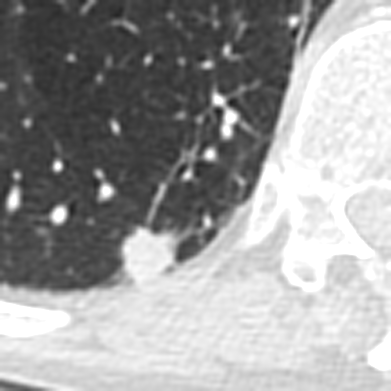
CT of the lungs, transverse slice, magnified, lung window.
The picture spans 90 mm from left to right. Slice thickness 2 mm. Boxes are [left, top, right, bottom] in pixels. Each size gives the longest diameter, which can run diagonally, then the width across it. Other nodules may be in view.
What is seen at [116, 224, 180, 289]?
Solid nodule, about 1.7 x 1.3 cm.